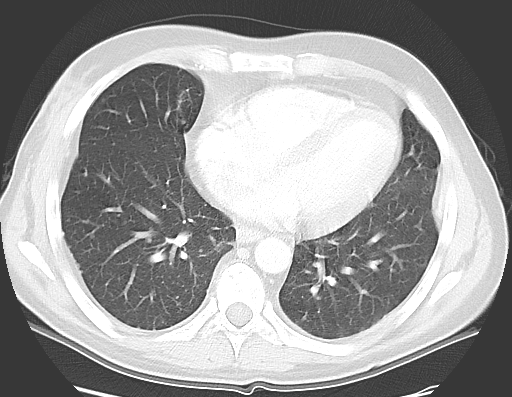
CT of the chest, contrast-enhanced, transverse slice, lung window.
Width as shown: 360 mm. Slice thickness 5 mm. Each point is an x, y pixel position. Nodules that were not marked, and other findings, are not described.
Findings: There are two pulmonary nodules on this slice. (1) Nodule, 4 mm, in the right lower lung, away from the chest wall, at (149, 240). (2) 4 mm lesion in the right lung, anterior, at (184, 122).
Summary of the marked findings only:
Multiple pulmonary nodules in the right lung, up to 4 mm here.